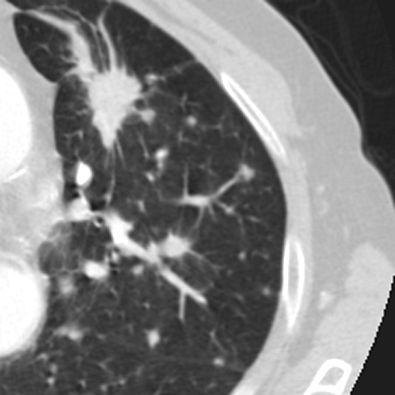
CT of the chest, six enlarged axial slices from top to bottom, lung window (level -450, width 1500 HU).
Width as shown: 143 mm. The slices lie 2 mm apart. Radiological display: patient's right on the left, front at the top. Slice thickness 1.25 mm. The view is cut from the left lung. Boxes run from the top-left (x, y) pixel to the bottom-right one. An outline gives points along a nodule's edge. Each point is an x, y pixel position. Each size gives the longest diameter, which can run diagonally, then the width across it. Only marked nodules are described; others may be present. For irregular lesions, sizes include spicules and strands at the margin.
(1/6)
Nine lesions are seen on this slice. (1) 0.8 x 0.6 cm solid pulmonary nodule in the left lung, within (60, 274) to (75, 295). (2) 0.9 x 0.4 cm pulmonary nodule in the left lung, within (58, 326) to (81, 338). (3) Solid mass, 3.1 x 2.0 cm, in the left lung, within (86, 67) to (142, 150). (4) Pulmonary nodule, 0.4 x 0.3 cm, in the left lung, away from the chest wall, within (134, 266) to (144, 275). (5) Pulmonary nodule, 0.6 x 0.5 cm, in the left lung, within (140, 110) to (157, 122). (6) Pulmonary nodule, 0.6 x 0.5 cm, in the left lung, away from the chest wall, within (147, 330) to (159, 347). (7) Solid pulmonary nodule, 1.6 x 0.8 cm, in the left lung, within (149, 235) to (193, 256). (8) Pulmonary nodule, 0.4 x 0.3 cm, in the left lung, within (186, 116) to (195, 124). (9) Pulmonary nodule, 0.5 x 0.4 cm, in the left lung, close to the pleura, within (240, 166) to (254, 178).
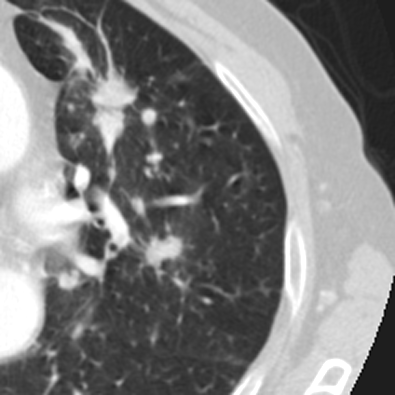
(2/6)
Six lesions are seen on this slice. (1) Solid pulmonary nodule, 0.8 x 0.7 cm, in the left lung, within (60, 272) to (79, 288). (2) 3.2 x 1.8 cm solid mass in the left lung, within (91, 67) to (139, 155). (3) Pulmonary nodule, 0.7 x 0.5 cm, in the left lung, away from the chest wall, within (130, 198) to (144, 215). (4) Pulmonary nodule, 0.6 x 0.5 cm, in the left lung, away from the chest wall, within (142, 108) to (155, 124). (5) 0.6 x 0.4 cm pulmonary nodule in the left lung, within (145, 153) to (161, 163). (6) 1.5 x 1.2 cm solid pulmonary nodule in the left lung, within (147, 235) to (183, 269).
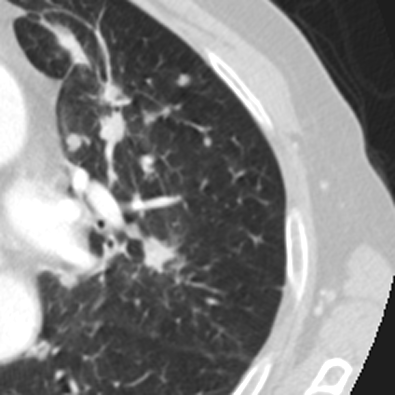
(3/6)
This slice shows at least eight nodules. (1) 0.9 x 0.6 cm pulmonary nodule in the left lung, within (27, 343) to (49, 359). (2) 0.7 x 0.6 cm pulmonary nodule in the left lung, within (65, 134) to (83, 150). (3) 1.3 x 1.1 cm solid pulmonary nodule in the left lung, within (101, 110) to (128, 142). (4) Pulmonary nodule, 0.5 x 0.4 cm, in the left lung, within (142, 157) to (154, 165). (5) Irregular nodule or cluster of touching nodules, 2.0 x 1.1 cm, in the left lung, outline 128,228 127,232 130,236 145,242 145,262 157,271 161,270 161,265 166,260 176,256 174,250 163,245 155,237 147,237 139,226. (6) 1.0 x 0.4 cm irregular nodule or cluster of touching nodules in the left lung, outline 170,107 163,109 159,115 149,114 147,121 153,122 162,116 167,116. (7) 0.5 x 0.4 cm pulmonary nodule in the left lung, within (179, 76) to (191, 85). (8) Pulmonary nodule, 0.4 x 0.4 cm, in the left lung, away from the chest wall, within (203, 135) to (213, 146).
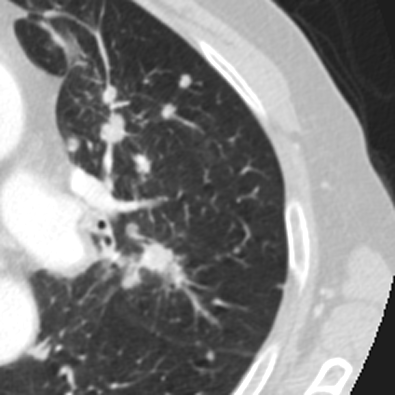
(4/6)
At least eight nodules are seen on this slice. (1) 1.0 x 0.7 cm pulmonary nodule in the left lung, within (27, 338) to (51, 360). (2) Pulmonary nodule, 0.6 x 0.5 cm, in the left lung, within (67, 136) to (81, 150). (3) Solid pulmonary nodule, 1.1 x 0.9 cm, in the left lung, within (101, 114) to (124, 142). (4) 0.9 x 0.7 cm pulmonary nodule in the left lung, away from the chest wall, within (132, 153) to (152, 174). (5) Cluster of touching nodules or irregular nodule, 2.3 x 1.8 cm, in the left lung, within (123, 242) to (185, 290). (6) 0.7 x 0.4 cm pulmonary nodule in the left lung, within (164, 104) to (176, 120). (7) Pulmonary nodule, 0.7 x 0.5 cm, in the left lung, subpleural, within (179, 73) to (193, 88). (8) Pulmonary nodule, 0.4 x 0.3 cm, in the left lung, within (207, 351) to (215, 360).
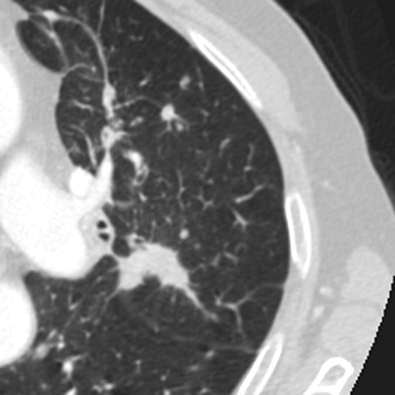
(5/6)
At least five lesions are seen on this slice. (1) 0.5 x 0.4 cm pulmonary nodule in the left lung, within (37, 345) to (46, 358). (2) Irregular mass or group of merging nodules, 3.0 x 2.3 cm, in the left lung, within (114, 244) to (193, 298). (3) 0.6 x 0.5 cm pulmonary nodule in the left lung, away from the chest wall, within (162, 106) to (176, 122). (4) 0.5 x 0.4 cm pulmonary nodule in the left lung, within (179, 76) to (191, 86). (5) Pulmonary nodule, 0.4 x 0.3 cm, in the left lung, surrounded by aerated lung, within (181, 229) to (189, 239).
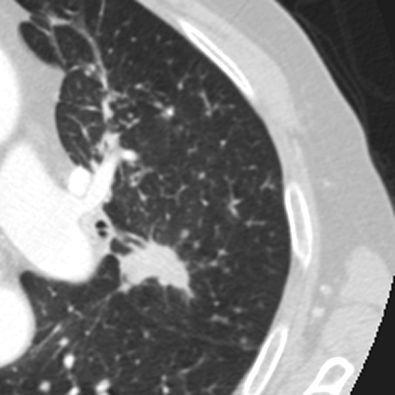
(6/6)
Two nodules are seen on this slice. (1) Pulmonary nodule, 0.4 x 0.4 cm, in the left lung, surrounded by aerated lung, within (39, 382) to (47, 392). (2) 2.7 x 2.0 cm solid pulmonary nodule in the left lung, within (121, 242) to (189, 291).
Conclusion: Multiple pulmonary lesions in the left lung.